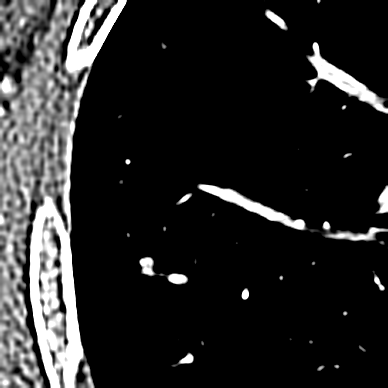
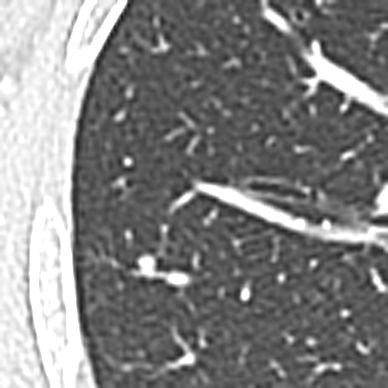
Chest CT, axial slice, magnified, mediastinal window, then lung window.
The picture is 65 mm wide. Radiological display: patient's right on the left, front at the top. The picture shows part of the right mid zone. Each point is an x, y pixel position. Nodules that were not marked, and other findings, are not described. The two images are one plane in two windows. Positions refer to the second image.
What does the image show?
This slice shows a nodule of about 0.4 x 0.4 cm in the right mid lung.
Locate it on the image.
Location on the image: (148, 265).